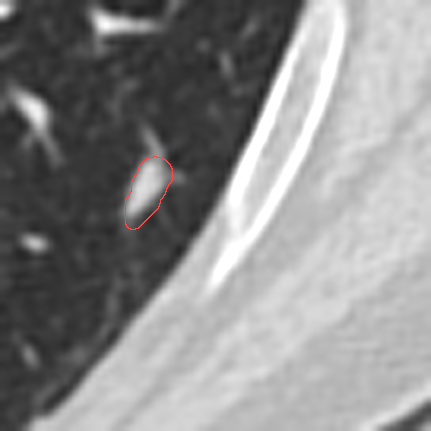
Chest CT, magnified axial slice, lung window.
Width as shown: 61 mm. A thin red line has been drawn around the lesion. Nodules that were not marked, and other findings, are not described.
{"findings": "This slice shows an elongated nodule of about 11 x 5 mm in the lung, peripheral."}